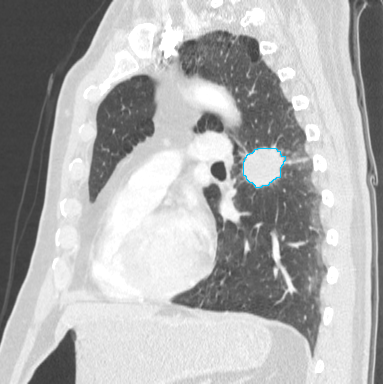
CT of the chest with intravenous contrast, sagittal reformat, lung window (level -600, width 1600 HU).
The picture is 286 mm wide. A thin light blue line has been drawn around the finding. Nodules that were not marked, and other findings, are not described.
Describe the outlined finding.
A solid mass is seen in the mid lung, posteriorly; it measures about 3.3 x 2.7 cm on this plane.
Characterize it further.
It is of uniform soft-tissue density and hides the vessels within it.